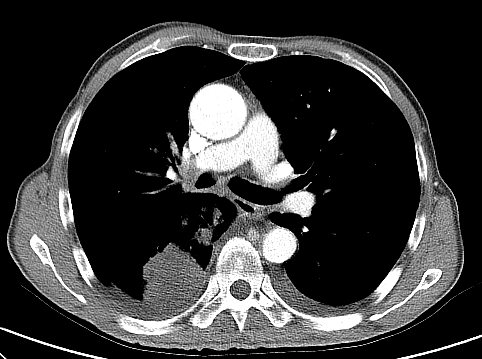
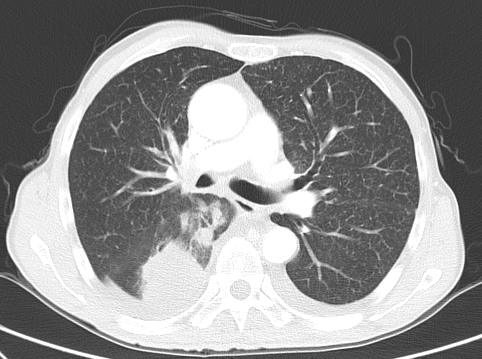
Chest CT, contrast-enhanced, transverse slice at the level of the middle lung zones, mediastinal window, then lung window.
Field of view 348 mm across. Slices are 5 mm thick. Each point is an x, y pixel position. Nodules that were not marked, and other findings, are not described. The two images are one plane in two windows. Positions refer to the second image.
This slice shows a solid mass of about 56 by 45 mm in the right mid zone, posterior. It is of uniform soft-tissue density and hides the vessels within it. On the soft-tissue window it remains visible, about 20 HU. It lies at (172, 279). A lung mass over 3 cm is treated as cancer until proven otherwise and usually needs PET/CT and tissue sampling.